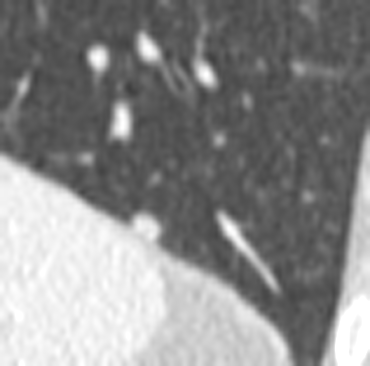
Chest CT, magnified sagittal reconstruction, lung window (level -600, width 1600 HU).
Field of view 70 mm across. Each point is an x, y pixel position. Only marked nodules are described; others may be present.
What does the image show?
There is a nodule in the lung, measuring about 5 mm.
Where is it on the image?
It lies at (147, 222).